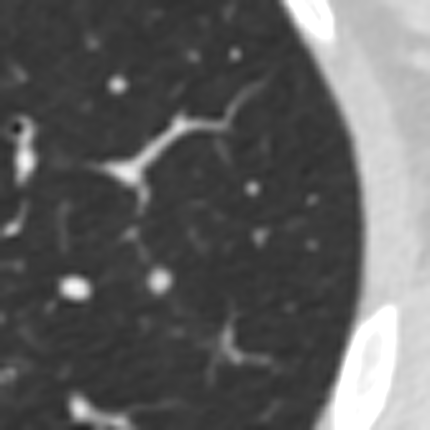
Chest CT, transverse slice, magnified, lung window.
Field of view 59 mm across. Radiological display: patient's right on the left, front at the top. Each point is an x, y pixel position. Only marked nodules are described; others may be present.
- Findings: This slice shows a nodule of about 0.4 x 0.4 cm in the lung, away from the chest wall.
- Position: (161, 283).
- Impression: Nodule in the lung, 0.4 cm.